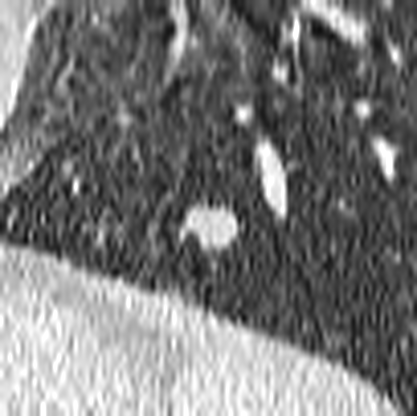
CT of the chest, magnified sagittal reformatted image, lung window.
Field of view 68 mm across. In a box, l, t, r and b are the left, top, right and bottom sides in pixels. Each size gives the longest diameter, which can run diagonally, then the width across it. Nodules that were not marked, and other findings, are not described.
On this image: A solid nodule is seen in the lung; it measures about 0.9 x 0.8 cm on this plane. Position: l=188, t=208, r=240, b=253.
Impression: Solid nodule in the lung, mean diameter 0.9 cm.